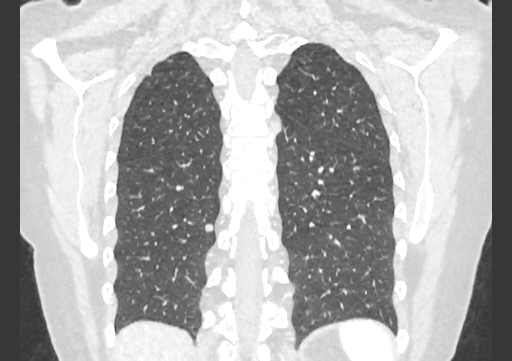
CT of the lungs, contrast-enhanced, coronal reconstruction, lung window settings.
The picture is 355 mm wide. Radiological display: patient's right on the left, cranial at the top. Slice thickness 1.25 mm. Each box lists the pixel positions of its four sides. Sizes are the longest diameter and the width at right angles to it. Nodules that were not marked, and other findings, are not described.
A pulmonary nodule is seen in the right lower lung; it measures about 0.7 x 0.6 cm on this plane. Its bounding box is left=206, top=224, right=213, bottom=232.